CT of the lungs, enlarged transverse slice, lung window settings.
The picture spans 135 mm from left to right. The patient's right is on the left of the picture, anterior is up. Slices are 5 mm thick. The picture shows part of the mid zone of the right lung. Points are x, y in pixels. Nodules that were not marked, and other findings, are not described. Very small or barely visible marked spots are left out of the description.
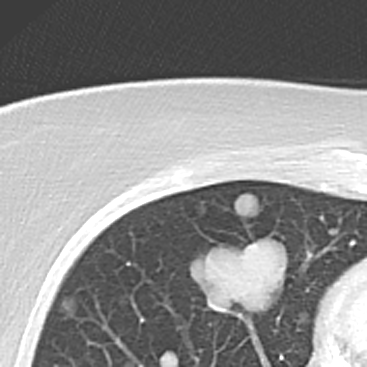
On this image: At least three lesions are seen on this slice. (1) 6 mm lung nodule in the right lung, at (68, 307). (2) Solid mass, 36 x 26 mm, in the right mid lung, at (254, 279). (3) 11 x 10 mm lung nodule in the right lung, peripheral, at (250, 203).
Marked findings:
Multiple pulmonary lesions, up to 36 mm here.